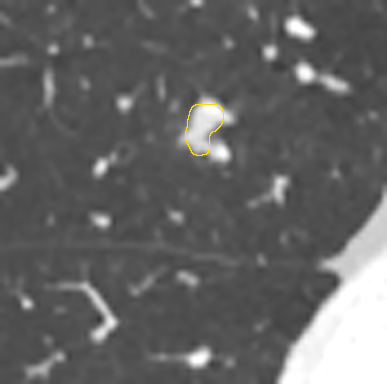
CT of the chest, targeted coronal reconstruction, lung window settings.
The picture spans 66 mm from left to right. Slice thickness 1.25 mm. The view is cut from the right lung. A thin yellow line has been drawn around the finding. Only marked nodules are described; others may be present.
{"findings": "A solid lung nodule is seen in the right lung; it measures about 9 x 5 mm on this plane."}